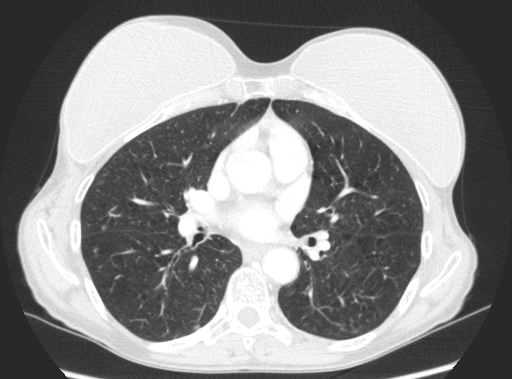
CT of the chest, axial slice at the level of the middle lung zones, lung window.
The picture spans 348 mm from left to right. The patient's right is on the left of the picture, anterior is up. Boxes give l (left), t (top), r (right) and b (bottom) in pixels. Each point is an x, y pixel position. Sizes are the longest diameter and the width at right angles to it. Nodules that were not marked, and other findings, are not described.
On this image: Three nodules are seen on this slice. (1) Nodule, 0.5 x 0.4 cm, in the mid zone of the right lung, subpleural, at (95, 251). (2) Nodule, 0.5 x 0.3 cm, in the right mid lung, at (104, 227). (3) 0.6 x 0.3 cm nodule in the right mid zone, posteriorly, abutting the mediastinal or hilar structures, within l=193, t=324, r=200, b=329.
Impression: Multiple pulmonary nodules in the right lung, up to 0.6 cm here.